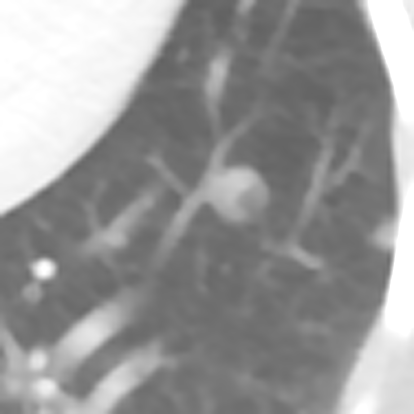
Thoracic CT, axial slice, magnified, lung window (level -600, width 1500 HU).
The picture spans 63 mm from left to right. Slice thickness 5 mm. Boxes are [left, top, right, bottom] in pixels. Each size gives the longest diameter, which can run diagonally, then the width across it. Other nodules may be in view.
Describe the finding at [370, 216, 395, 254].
Nodule in the lung, against the costal pleura, about 0.6 x 0.4 cm.
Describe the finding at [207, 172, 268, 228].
Rounded solid nodule in the lung, surrounded by aerated lung, about 0.9 x 0.9 cm.